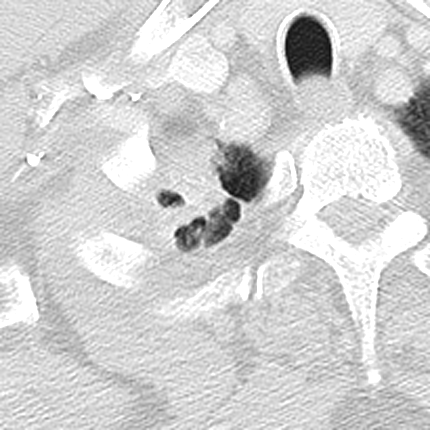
CT of the chest, series of six magnified axial images, cranial to caudal, lung window settings.
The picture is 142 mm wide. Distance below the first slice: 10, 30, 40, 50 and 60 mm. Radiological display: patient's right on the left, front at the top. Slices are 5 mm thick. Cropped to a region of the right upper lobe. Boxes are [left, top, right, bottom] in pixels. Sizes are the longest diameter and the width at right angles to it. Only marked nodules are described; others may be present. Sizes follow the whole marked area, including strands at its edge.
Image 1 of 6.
There is a solid lung mass in the right upper lobe, measuring about 33 x 22 mm. Position: [166, 138, 230, 230].
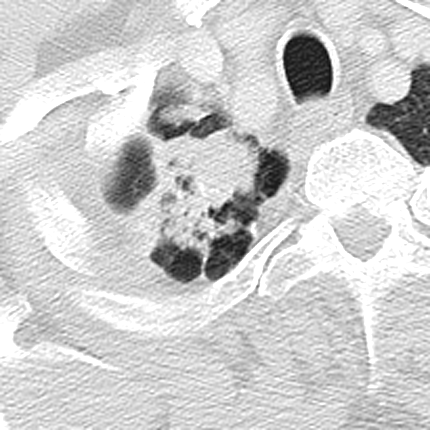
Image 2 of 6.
At this level it is about 53 x 46 mm. It lies within [117, 126, 259, 274].
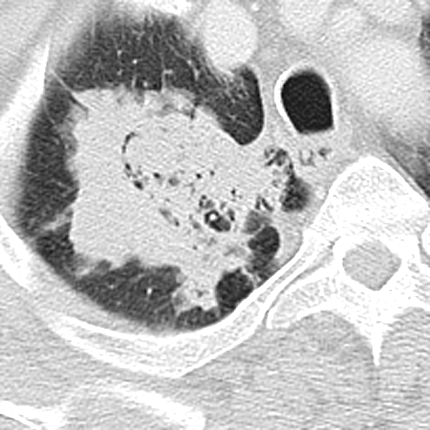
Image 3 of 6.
At this level it is about 89 x 76 mm. It lies within [44, 82, 301, 316].
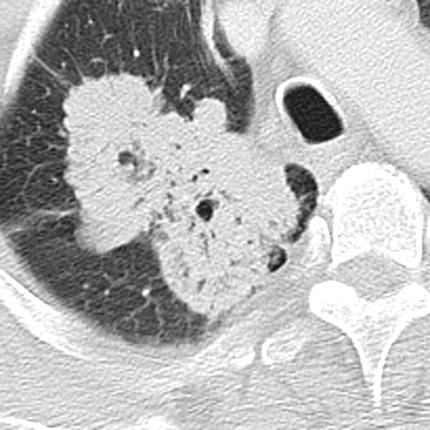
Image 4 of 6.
About 91 x 72 mm here. Its bounding box is [61, 71, 301, 320].
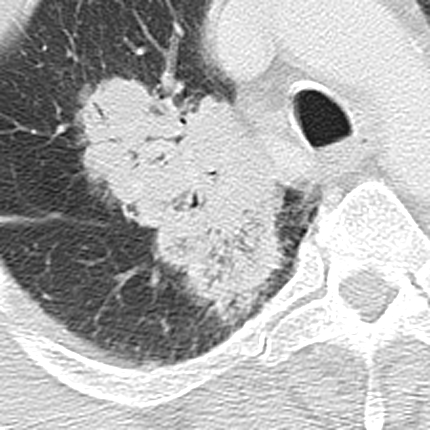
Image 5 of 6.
The lung mass measures about 94 x 55 mm here. Its bounding box is [73, 71, 284, 322].
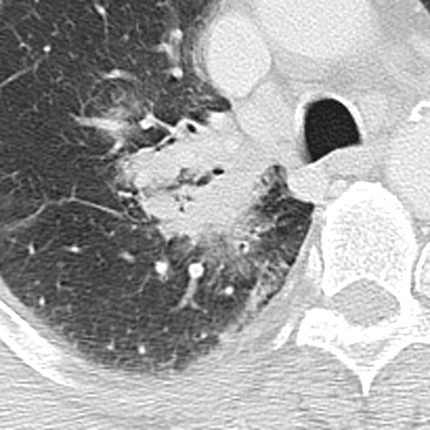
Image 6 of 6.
The lung mass measures about 54 x 47 mm here. Its bounding box is [124, 111, 278, 253].
Conclusion: Solid lung mass in the right upper lobe, up to 94 mm on these images. A lung mass over 3 cm is treated as cancer until proven otherwise and usually needs PET/CT and tissue sampling.